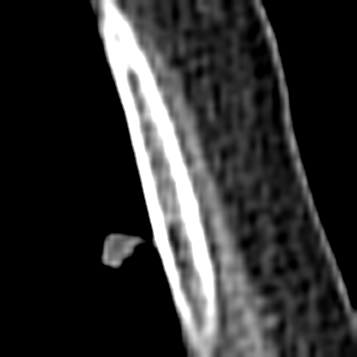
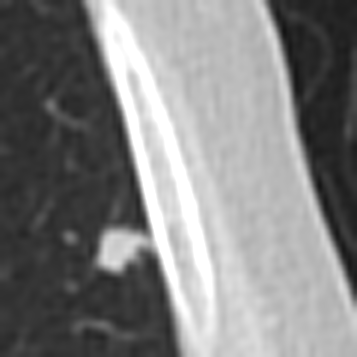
CT of the chest, transverse slice, magnified, mediastinal window, then lung window.
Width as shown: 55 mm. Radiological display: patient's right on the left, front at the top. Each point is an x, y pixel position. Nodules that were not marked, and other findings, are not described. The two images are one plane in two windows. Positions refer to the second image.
- Findings: This slice shows a solid nodule of about 0.7 x 0.6 cm in the lung, in contact with the chest wall pleura.
- Position: (120, 250).
- Impression: Solid nodule in the lung, mean diameter 0.7 cm.